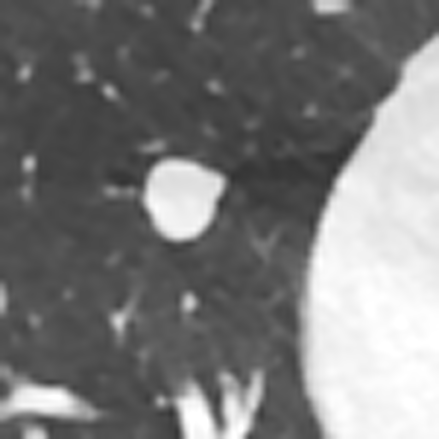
CT of the lungs, enlarged axial image, lung window (level -600, width 1500 HU).
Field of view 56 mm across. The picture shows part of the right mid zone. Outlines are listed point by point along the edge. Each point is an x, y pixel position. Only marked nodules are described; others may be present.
Description: This slice shows a solid lung nodule of about 11 x 10 mm in the mid zone of the right lung, away from the chest wall. Its edge follows 162,164 146,181 147,213 164,237 194,239 215,219 227,179 188,164.
Conclusion: 11 mm solid lung nodule in the right mid lung.